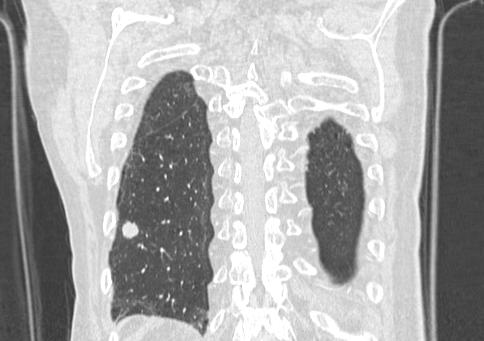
CT of the chest, coronal reformat, lung window settings.
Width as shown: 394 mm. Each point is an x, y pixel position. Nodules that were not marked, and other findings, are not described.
On this image: This plane shows a solid nodule of about 1.3 x 1.1 cm in the right lower zone. It is of uniform soft-tissue density and hides the vessels within it. Location on the image: (130, 229).
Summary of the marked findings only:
Right lower lung: solid nodule, 1.3 cm.